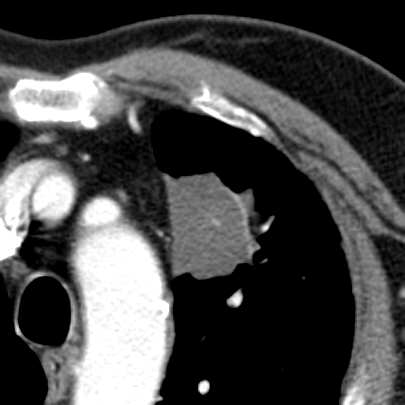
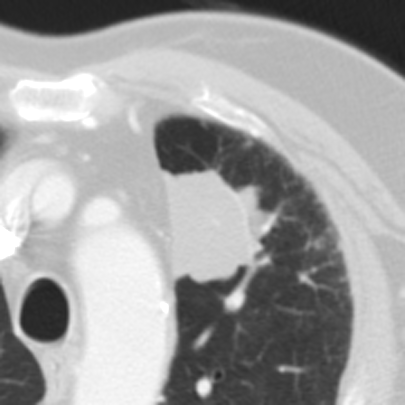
Thoracic CT, targeted axial image, mediastinal window, then lung window.
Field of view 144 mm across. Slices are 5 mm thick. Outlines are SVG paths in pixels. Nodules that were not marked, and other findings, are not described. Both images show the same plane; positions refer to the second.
FINDINGS: This slice shows a solid mass of about 4.7 x 4.3 cm in the lung. On the soft-tissue window it remains visible, about 10 HU. Its outline runs through M168 168L172 187L166 227L175 280L216 285L237 279L242 268L263 256V238L272 229L265 200L251 186L231 183L220 170Z.
Impression: Solid mass in the lung, 4.7 cm.